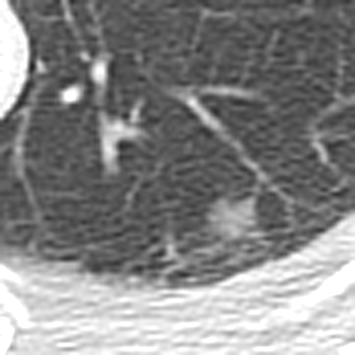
Thoracic CT, magnified axial slice, lung window settings.
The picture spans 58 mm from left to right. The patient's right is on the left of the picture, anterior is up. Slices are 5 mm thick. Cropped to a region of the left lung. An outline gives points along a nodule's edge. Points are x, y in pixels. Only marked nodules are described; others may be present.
- Findings: This slice shows a solid nodule of about 9 mm in the left lung.
- Position: Its outline runs through 260,199 213,205 213,227 225,239 243,243 256,233.